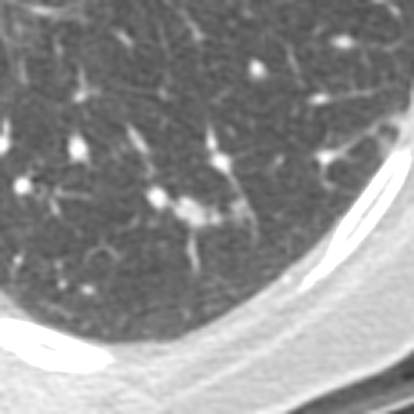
CT of the lungs, series of six enlarged axial images, cranial to caudal, lung window (level -600, width 1600 HU).
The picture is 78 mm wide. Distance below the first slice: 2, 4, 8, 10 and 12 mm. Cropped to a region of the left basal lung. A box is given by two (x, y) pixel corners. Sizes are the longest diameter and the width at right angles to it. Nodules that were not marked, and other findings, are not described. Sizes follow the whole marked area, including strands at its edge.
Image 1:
A solid nodule is seen in the left basal lung; it measures about 7 by 5 mm on this slice. It is larger on the slices below. Its bounding box is (178, 200)-(210, 231).
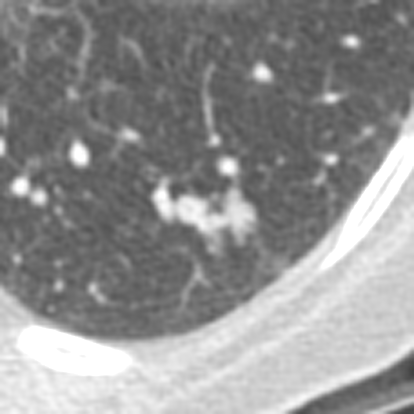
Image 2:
This slice shows an irregular nodule or cluster of touching nodules of about 16 by 10 mm in the left basal zone. It lies within (178, 190)-(257, 242).
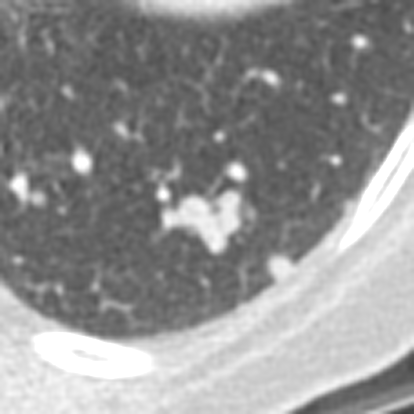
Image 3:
There are three pulmonary nodules on this slice. (1) Nodule, 3 mm, in the left lung, within (33, 193)-(46, 206). (2) Solid nodule, 15 by 12 mm, in the left basal lung, peripheral, within (163, 192)-(239, 256). (3) Nodule, 6 by 4 mm, in the left lung, in contact with the chest wall pleura, within (269, 256)-(293, 282).
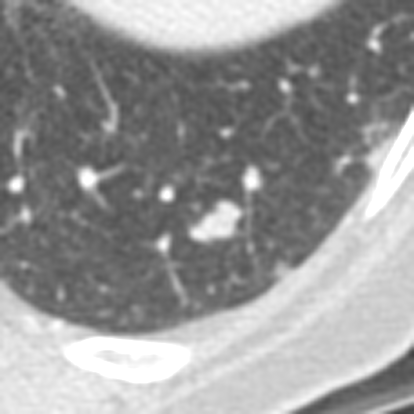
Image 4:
This slice shows two pulmonary nodules. (1) 10 by 6 mm solid nodule in the basal zone of the left lung, within (192, 203)-(242, 246). (2) Nodule, 4 mm, in the left lung, within (274, 261)-(289, 279).
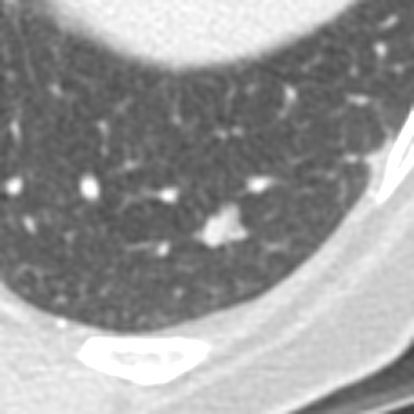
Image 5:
There is a solid nodule in the left basal zone, measuring about 11 by 8 mm. Its bounding box is (196, 203)-(249, 250).
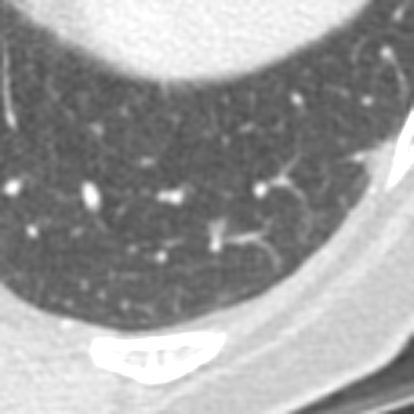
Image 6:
This slice shows a solid nodule of about 5 by 3 mm in the left basal zone. It is larger on the slices above. Its bounding box is (211, 218)-(228, 241).
IMPRESSION: Multiple pulmonary nodules in the left lung.